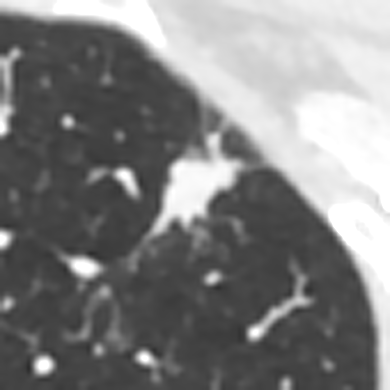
Thoracic CT, targeted transverse slice, lung window (level -550, width 1400 HU).
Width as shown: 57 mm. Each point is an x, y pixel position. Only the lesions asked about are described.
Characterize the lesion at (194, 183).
Solid nodule in the lung, subpleural, about 13 by 7 mm. It is dense throughout, with no ground-glass part.